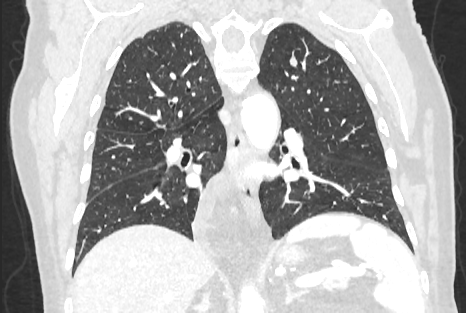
Thoracic CT, contrast-enhanced, coronal reconstruction, lung window.
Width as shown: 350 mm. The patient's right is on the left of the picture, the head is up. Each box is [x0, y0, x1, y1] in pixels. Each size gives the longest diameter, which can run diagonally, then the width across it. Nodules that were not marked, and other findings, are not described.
Solid nodule in the left upper lobe, about 0.8 x 0.6 cm. It is dense throughout, with no ground-glass part. Its bounding box is [290, 57, 297, 66].